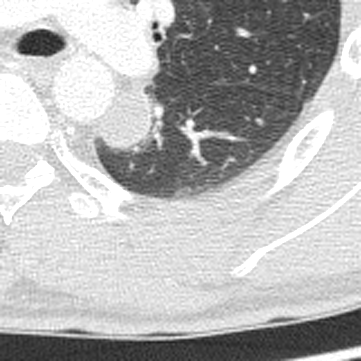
CT of the chest, enlarged axial slice, lung window (level -500, width 1500 HU).
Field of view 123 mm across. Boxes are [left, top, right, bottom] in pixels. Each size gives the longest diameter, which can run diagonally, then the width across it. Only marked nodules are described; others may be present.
- Findings: Ovoid solid nodule in the lung, against the mediastinum or hilum, about 21 x 16 mm.
- Appearance: It is dense throughout, with no ground-glass part.
- Position: Its bounding box is [99, 92, 149, 145].
- Impression: 21 mm solid nodule in the lung.